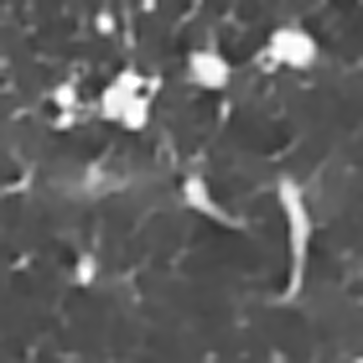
CT of the chest, three magnified axial slices from top to bottom, lung window settings.
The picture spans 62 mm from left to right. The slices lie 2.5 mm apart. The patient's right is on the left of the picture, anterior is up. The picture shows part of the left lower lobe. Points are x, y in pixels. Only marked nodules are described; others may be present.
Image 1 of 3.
Solid nodule in the left lower lobe, about 4 by 2 mm. It is larger on the slices below. Position: (98, 174).
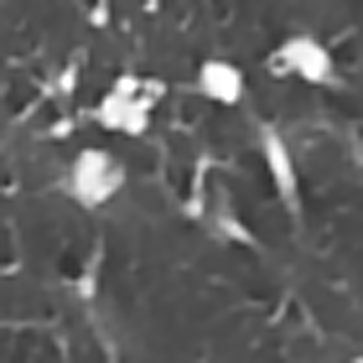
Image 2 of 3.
A rounded solid nodule is seen in the left lower lobe, surrounded by aerated lung; it measures about 10 by 9 mm on this slice. Position: (100, 179).
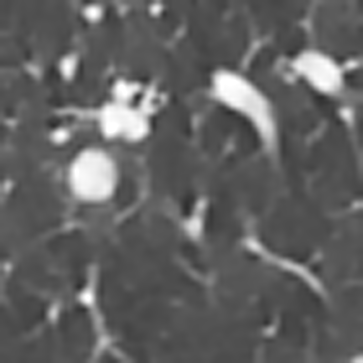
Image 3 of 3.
This slice shows a rounded solid nodule of about 10 by 9 mm in the left lower lobe, away from the chest wall. It is dense throughout, with no ground-glass part. It lies at (96, 182).
Impression: Solid nodule in the left lower lobe. It measures 10 by 9 mm on its widest slice and 8 mm from top to bottom, volume about 360 mm³.